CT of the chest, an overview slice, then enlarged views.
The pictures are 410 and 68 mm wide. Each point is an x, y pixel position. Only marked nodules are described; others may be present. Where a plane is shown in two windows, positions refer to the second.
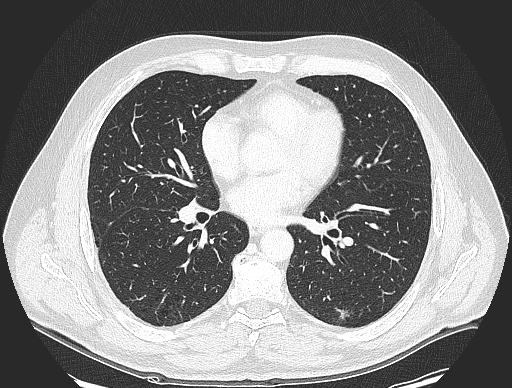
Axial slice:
There is a part-solid nodule in the left lung, posterior, peripheral, measuring about 8 mm. Location on the image: (345, 314).
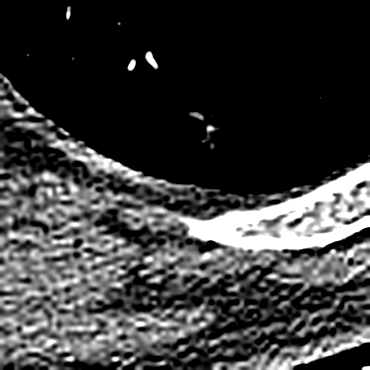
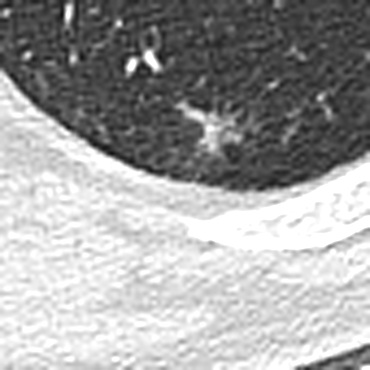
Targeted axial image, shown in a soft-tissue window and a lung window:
At this level it is about 8 mm. It lies about 6 mm from the chest wall pleura. Location on the image: (223, 131).
Summary: Part-solid nodule in the left lung, up to 8 mm on these images.